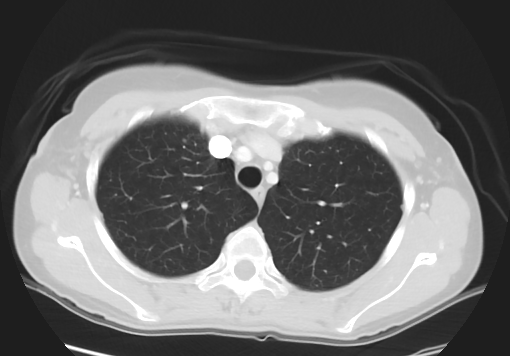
CT of the chest with intravenous contrast, transverse slice through the upper lungs, lung window (level -450, width 1500 HU).
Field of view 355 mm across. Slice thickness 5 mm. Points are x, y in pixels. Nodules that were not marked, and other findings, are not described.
Findings: There is a lung nodule in the left upper zone, against the costal pleura, measuring about 5 x 3 mm. Location on the image: (401, 206).
Summary: Upper zone of the left lung: lung nodule, 5 mm.